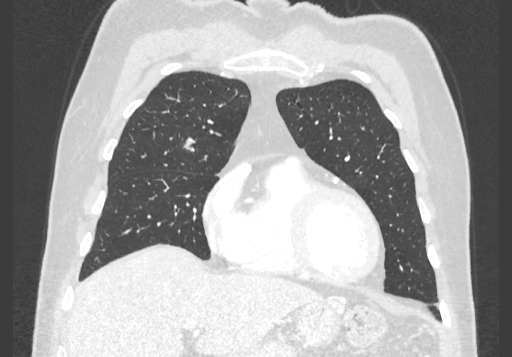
CT of the lungs with intravenous contrast, coronal reformatted image, lung window settings.
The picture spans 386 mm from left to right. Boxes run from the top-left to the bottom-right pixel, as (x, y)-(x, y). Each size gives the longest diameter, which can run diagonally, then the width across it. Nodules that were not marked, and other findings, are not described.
A solid pulmonary nodule is seen in the right lung; it measures about 9 x 5 mm on this plane. Location on the image: (185, 139)-(192, 149).